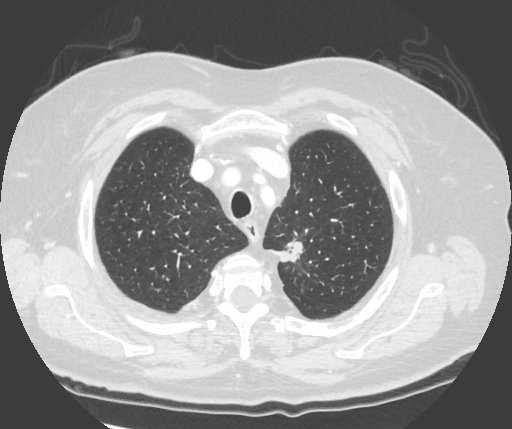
CT of the chest, axial slice at the level of the upper lung zones, lung window.
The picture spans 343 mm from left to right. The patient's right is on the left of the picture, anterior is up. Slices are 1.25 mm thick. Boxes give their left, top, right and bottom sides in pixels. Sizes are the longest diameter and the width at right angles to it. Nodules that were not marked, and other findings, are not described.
Description: A solid nodule is seen in the left upper lobe; it measures about 19 x 13 mm on this slice. Location on the image: left=275, top=242, right=302, bottom=261.